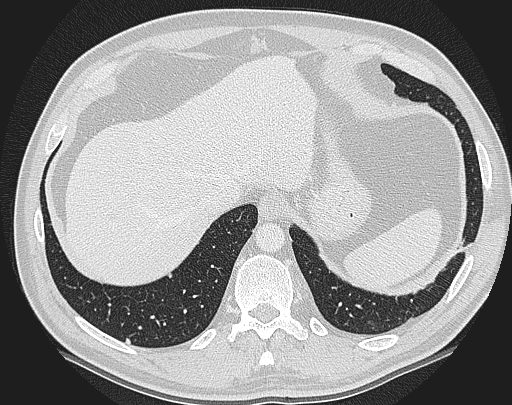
CT of the chest, contrast-enhanced, axial slice, lung window settings.
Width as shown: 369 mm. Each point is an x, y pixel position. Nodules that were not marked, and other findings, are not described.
Two nodules are seen on this slice. (1) 0.5 x 0.4 cm lung nodule in the right basal zone, posterior, in contact with the chest wall pleura, at (128, 342). (2) 0.4 x 0.3 cm lung nodule in the right basal lung, at (169, 275).